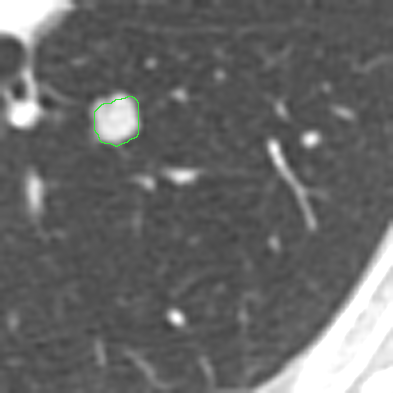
Chest CT, targeted axial slice, lung window.
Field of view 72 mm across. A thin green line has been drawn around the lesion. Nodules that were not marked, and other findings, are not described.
This slice shows a solid nodule of about 10 by 8 mm in the lung.